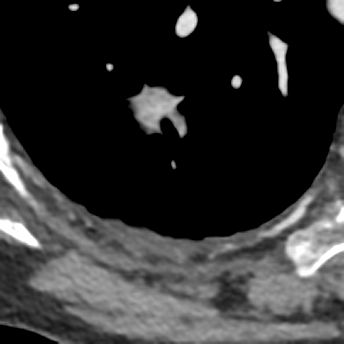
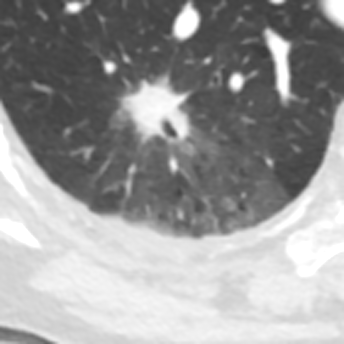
CT of the lungs, targeted axial image, mediastinal window, then lung window.
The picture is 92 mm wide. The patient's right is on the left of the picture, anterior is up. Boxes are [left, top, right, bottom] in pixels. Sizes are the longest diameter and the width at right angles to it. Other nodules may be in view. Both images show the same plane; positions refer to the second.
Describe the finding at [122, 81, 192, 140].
Irregularly shaped solid nodule in the lung, away from the chest wall, about 2.0 x 1.7 cm. It is of soft-tissue attenuation, about 50 HU.